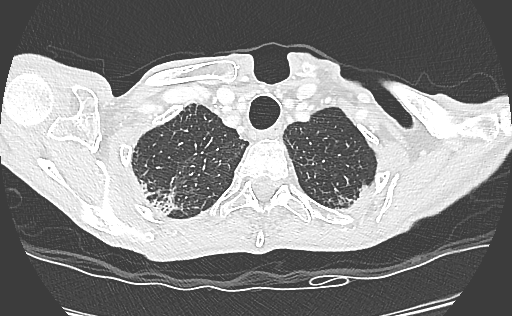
CT of the chest, contrast-enhanced, series of four axial images, cranial to caudal, lung window settings.
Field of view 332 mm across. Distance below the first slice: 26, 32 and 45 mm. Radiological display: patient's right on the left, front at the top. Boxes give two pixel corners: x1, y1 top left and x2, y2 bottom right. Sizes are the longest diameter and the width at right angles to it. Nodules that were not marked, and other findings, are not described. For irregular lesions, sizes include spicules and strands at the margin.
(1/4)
No nodule is marked on this slice.
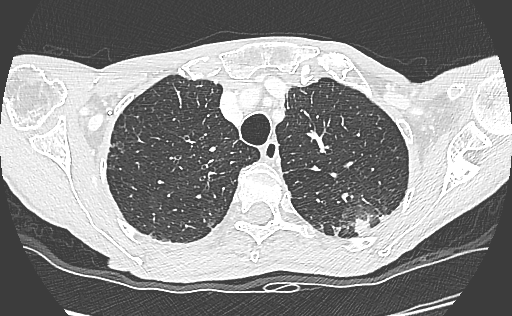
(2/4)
This slice shows a solid mass of about 2.7 x 1.2 cm in the left upper lung, posterior. It is larger on the slices below. It lies within x1=332 y1=216 x2=373 y2=235.
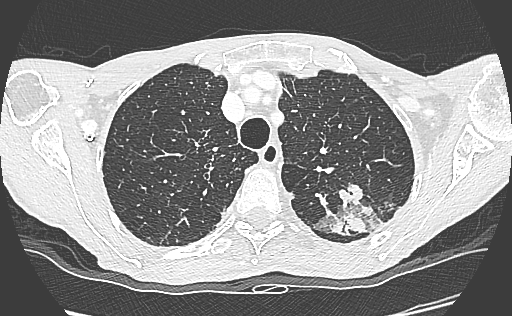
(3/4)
The mass measures about 4.6 x 3.4 cm here. Position: x1=312 y1=183 x2=383 y2=235.
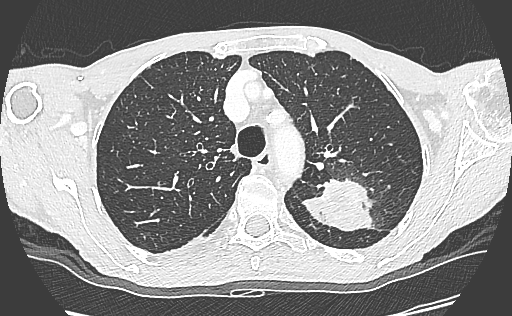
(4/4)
The mass measures about 5.0 x 3.4 cm here. Its bounding box is x1=301 y1=178 x2=376 y2=231.
Summary: Solid mass in the upper zone of the left lung, up to 5.0 cm on these images.